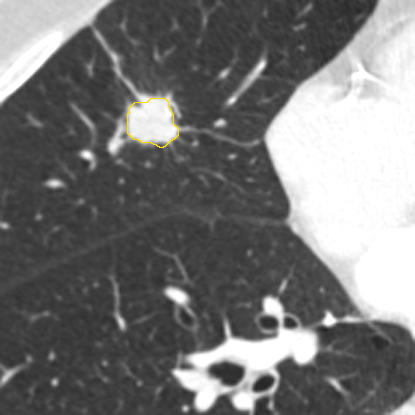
CT of the chest, axial image, magnified, lung window settings.
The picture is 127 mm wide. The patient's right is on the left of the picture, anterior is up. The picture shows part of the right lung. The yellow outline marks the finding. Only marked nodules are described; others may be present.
A solid lung nodule is seen in the right lung; it measures about 1.6 x 1.4 cm on this slice.